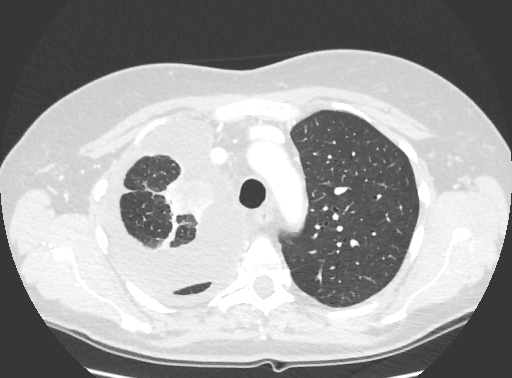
CT of the lungs with intravenous contrast, series of three axial images, cranial to caudal, lung window (level -600, width 1500 HU).
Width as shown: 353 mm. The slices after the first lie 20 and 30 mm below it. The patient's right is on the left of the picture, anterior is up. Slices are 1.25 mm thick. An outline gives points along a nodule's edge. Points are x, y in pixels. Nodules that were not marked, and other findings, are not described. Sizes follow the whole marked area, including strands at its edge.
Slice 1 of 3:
There is a solid mass in the right upper lobe, measuring about 3.9 x 2.9 cm. Its outline runs through 158,194 172,201 173,219 176,214 188,212 197,219 202,209 213,202 210,184 207,186 202,181 191,184 179,178 166,193.
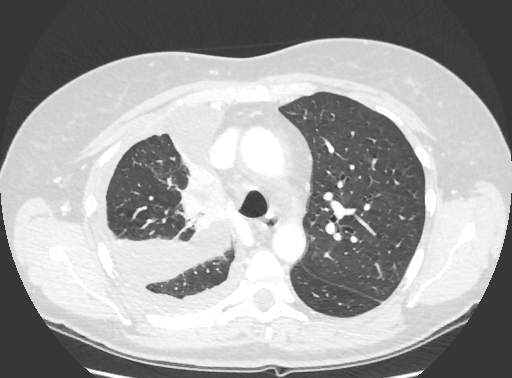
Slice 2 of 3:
It measures about 5.7 x 3.2 cm on this slice. It is dense throughout, with no ground-glass part. Outline: 182,150 191,176 186,190 180,192 182,205 187,210 187,219 197,219 196,230 204,229 226,216 227,194 216,174 188,161.
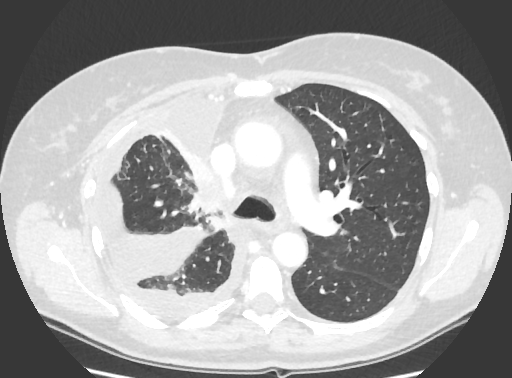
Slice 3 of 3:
The mass measures about 2.1 x 1.6 cm here. It is larger on the slices above. Its edge follows 198,180 201,186 201,190 198,193 196,193 197,199 209,202 218,202 219,195 216,191 215,185 209,181.
Summary: Solid mass in the right upper lobe, up to 5.7 cm on these images.